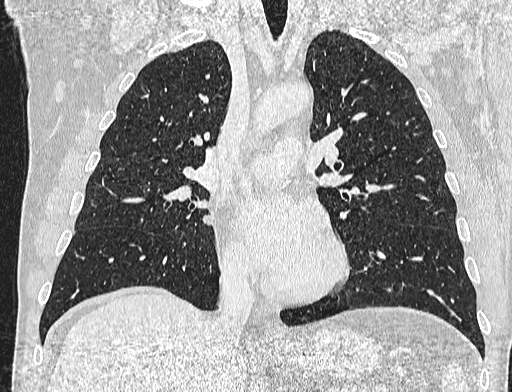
Thoracic CT, contrast-enhanced, coronal reformatted image, lung window settings.
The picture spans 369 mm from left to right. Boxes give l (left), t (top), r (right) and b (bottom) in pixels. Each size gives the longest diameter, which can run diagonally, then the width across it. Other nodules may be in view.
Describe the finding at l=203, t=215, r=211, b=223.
Solid nodule in the right lung, about 0.7 x 0.7 cm. It is of uniform soft-tissue density and hides the vessels within it.